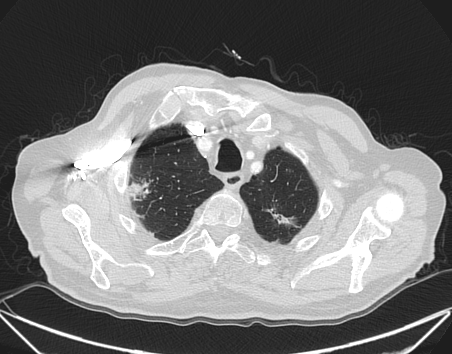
Thoracic CT, transverse slice, lung window.
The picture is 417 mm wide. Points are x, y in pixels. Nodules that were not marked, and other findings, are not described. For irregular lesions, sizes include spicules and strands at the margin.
- Findings: This slice shows at least two nodules. (1) Cluster of touching nodules or irregular nodule, 1.9 x 1.4 cm, in the right upper lobe, against the costal pleura, at (136, 189). (2) Nodule, 1.2 x 0.7 cm, in the left upper lobe, posterior, at (284, 220).
- Impression: Multiple pulmonary nodules in both lungs, up to 1.9 cm here.